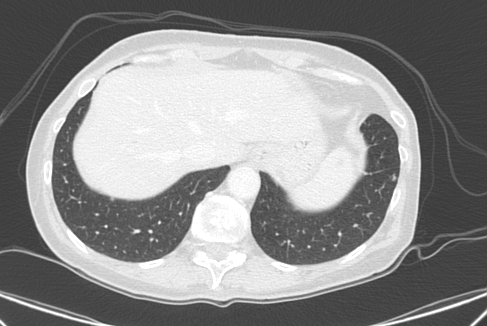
Chest CT with intravenous contrast, axial slice, lung window.
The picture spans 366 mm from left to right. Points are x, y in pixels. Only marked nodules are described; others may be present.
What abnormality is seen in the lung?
There is a nodule in the left lower zone, abutting the pleura, measuring about 0.7 x 0.4 cm.
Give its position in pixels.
It lies at (394, 178).